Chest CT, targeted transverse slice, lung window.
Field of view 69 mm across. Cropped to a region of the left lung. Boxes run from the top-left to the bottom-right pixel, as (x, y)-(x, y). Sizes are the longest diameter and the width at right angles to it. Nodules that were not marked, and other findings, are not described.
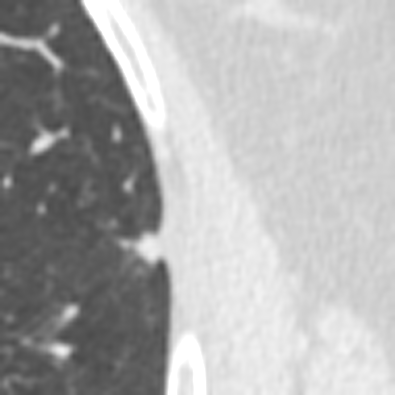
- Findings: There is a solid nodule in the left lung, measuring about 6 mm.
- Position: (137, 237)-(165, 265).